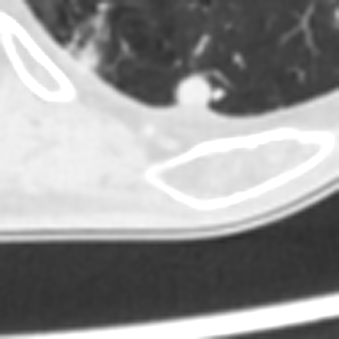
Thoracic CT, enlarged transverse slice, lung window (level -550, width 1400 HU).
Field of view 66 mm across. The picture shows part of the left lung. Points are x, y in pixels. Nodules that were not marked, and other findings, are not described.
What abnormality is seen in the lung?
This slice shows a solid nodule of about 0.9 x 0.7 cm in the left lung, against the costal pleura.
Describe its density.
It is of uniform soft-tissue density and hides the vessels within it.
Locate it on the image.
Location on the image: (194, 94).